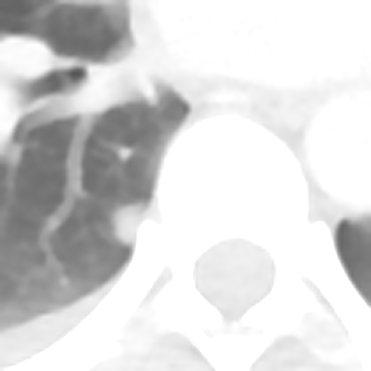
CT of the lungs, transverse slice, magnified, lung window settings.
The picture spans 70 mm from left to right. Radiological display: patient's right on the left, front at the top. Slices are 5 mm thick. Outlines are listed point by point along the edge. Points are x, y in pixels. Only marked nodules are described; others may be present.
Nodule in the lung, about 9 x 6 mm. Its outline runs through (149, 205) (135, 202) (121, 209) (117, 238) (127, 248) (140, 235).